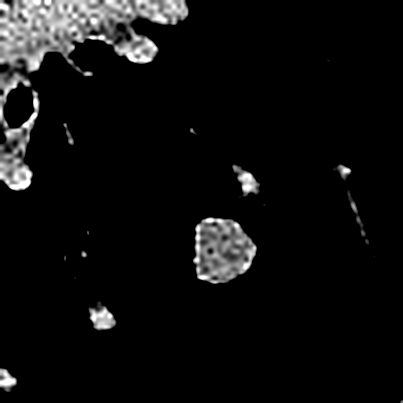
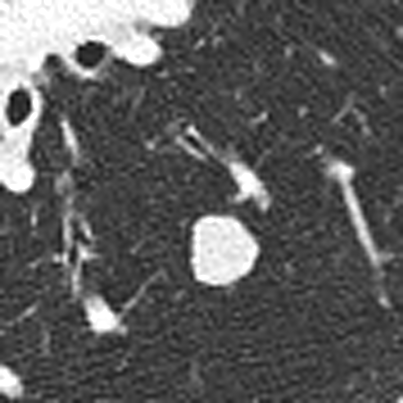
Thoracic CT, several views of one nodule.
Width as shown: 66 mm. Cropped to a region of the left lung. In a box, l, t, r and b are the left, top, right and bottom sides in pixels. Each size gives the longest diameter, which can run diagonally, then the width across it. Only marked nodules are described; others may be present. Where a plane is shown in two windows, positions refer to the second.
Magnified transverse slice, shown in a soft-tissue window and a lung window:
A round solid nodule is seen in the left lung, surrounded by aerated lung; it measures about 13 by 13 mm on this slice. Position: l=190, t=217, r=262, b=289.
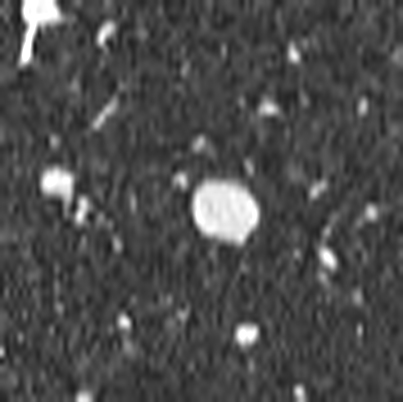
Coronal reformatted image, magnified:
It measures about 13 by 11 mm on this plane. Location on the image: l=191, t=174, r=261, b=242.
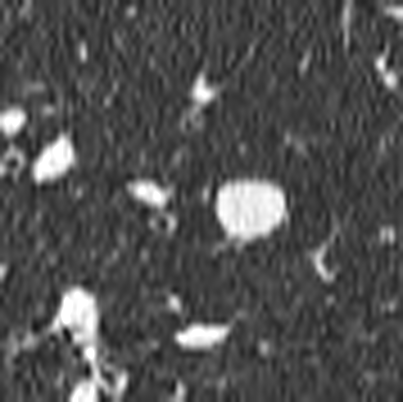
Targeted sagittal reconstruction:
At this level it is about 13 by 12 mm. Location on the image: l=217, t=174, r=290, b=242.
Impression: Solid nodule in the left lung. It measures 13 by 13 mm on its widest slice and 11 mm from top to bottom, volume about 870 mm³.